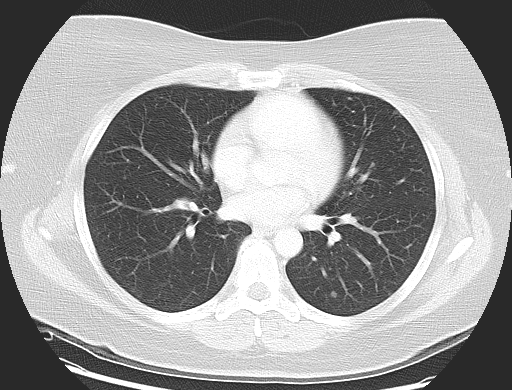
CT of the chest, contrast-enhanced, six axial slices from top to bottom, lung window.
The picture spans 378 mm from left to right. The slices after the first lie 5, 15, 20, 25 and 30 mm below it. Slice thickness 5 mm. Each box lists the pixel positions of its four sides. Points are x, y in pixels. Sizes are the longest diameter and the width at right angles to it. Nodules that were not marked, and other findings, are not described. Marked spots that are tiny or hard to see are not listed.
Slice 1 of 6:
A nodule is seen in the left lung, posteriorly; it measures about 5 mm on this slice. It lies at (334, 295).
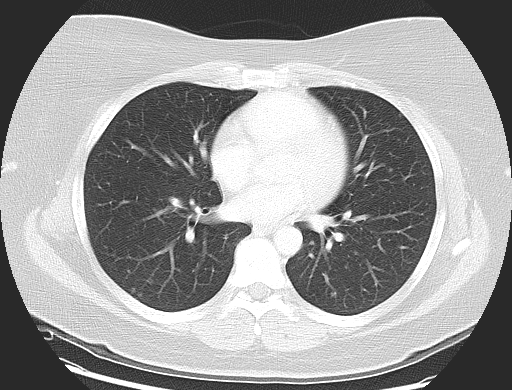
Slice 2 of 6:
This slice shows two pulmonary nodules. (1) 5 mm nodule in the left lung, posterior, within left=331, top=292, right=337, bottom=297. (2) Nodule, 4 mm, in the left lung, surrounded by aerated lung, at (391, 170).
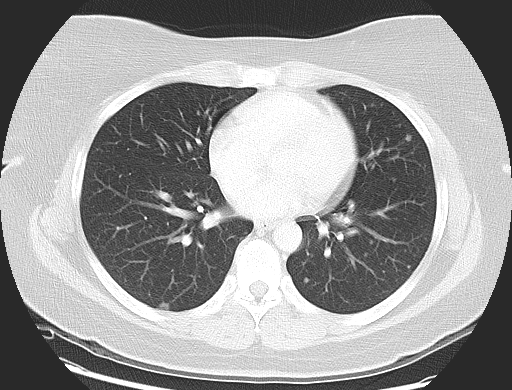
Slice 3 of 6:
This slice shows seven pulmonary nodules. (1) 10 by 6 mm nodule in the right lower lung, posterior, abutting the pleura, within left=158, top=302, right=170, bottom=309. (2) Nodule, 4 mm, in the left lower lung, posteriorly, at (306, 280). (3) Nodule, 5 by 2 mm, in the left lower lung, posterior, surrounded by aerated lung, at (366, 253). (4) 3 mm nodule in the left lower zone, surrounded by aerated lung, at (371, 242). (5) 4 mm nodule in the left lower lung, away from the chest wall, at (394, 180). (6) 6 mm nodule in the left lower lung, anterior, peripheral, within left=405, top=135, right=411, bottom=142. (7) Nodule, 3 mm, in the left lower lobe, posterior, at (409, 267).
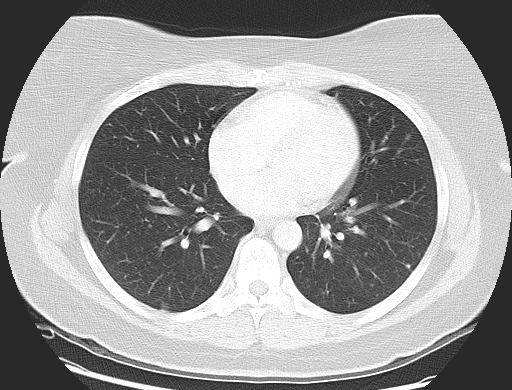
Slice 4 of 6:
At least three nodules are seen on this slice. (1) Nodule, 4 mm, in the lower zone of the left lung, posterior, away from the chest wall, at (366, 254). (2) Nodule, 3 mm, in the lower zone of the left lung, posterior, at (371, 286). (3) Nodule, 4 mm, in the left lower lobe, posterior, at (408, 267).
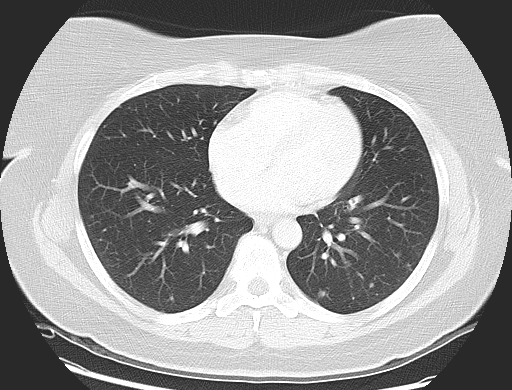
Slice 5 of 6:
There are four pulmonary nodules on this slice. (1) 5 mm nodule in the right lower zone, posterior, subpleural, at (172, 298). (2) 7 by 5 mm nodule in the left lower zone, posteriorly, subpleural, within left=317, top=291, right=325, bottom=297. (3) 5 mm nodule in the lower zone of the left lung, posterior, at (372, 285). (4) Nodule, 6 by 4 mm, in the left lower lobe, posterior, within left=407, top=263, right=413, bottom=271.
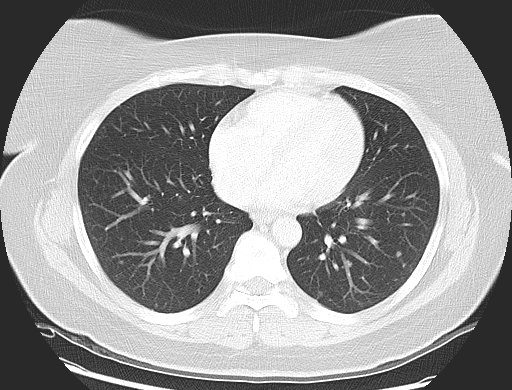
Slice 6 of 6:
This slice shows five pulmonary nodules. (1) Nodule, 5 mm, in the right lower lung, posterior, within left=118, top=260, right=124, bottom=264. (2) 6 by 4 mm nodule in the left lower zone, posteriorly, away from the chest wall, at (350, 263). (3) 5 mm nodule in the left lower zone, posterior, within left=396, top=252, right=402, bottom=258. (4) Nodule, 4 mm, in the left lower lung, surrounded by aerated lung, at (403, 214). (5) 4 mm nodule in the left lower lobe, posterior, at (403, 266).
Conclusion: Multiple pulmonary nodules in both lungs.